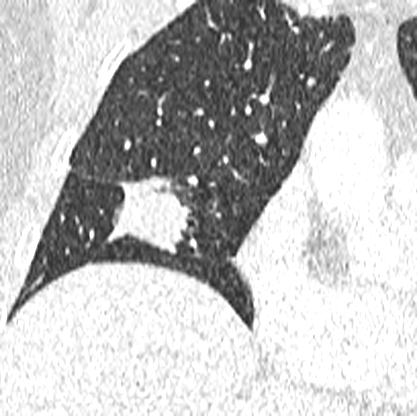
CT of the chest, magnified coronal reformat, lung window.
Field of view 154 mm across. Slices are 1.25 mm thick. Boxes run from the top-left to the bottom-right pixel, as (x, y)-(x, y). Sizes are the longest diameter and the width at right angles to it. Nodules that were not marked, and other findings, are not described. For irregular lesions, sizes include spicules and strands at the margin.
A solid mass is seen in the lung; it measures about 30 by 29 mm on this plane. Its bounding box is (110, 179)-(187, 249).